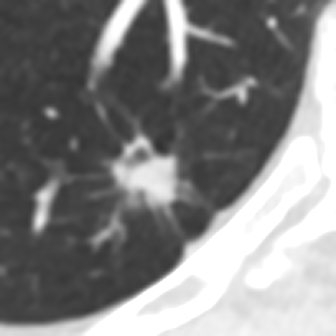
Chest CT, axial image, magnified, lung window settings.
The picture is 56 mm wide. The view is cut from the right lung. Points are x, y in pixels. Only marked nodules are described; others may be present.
FINDINGS: Solid lung nodule in the right lung, about 0.8 x 0.7 cm. Location on the image: (153, 177).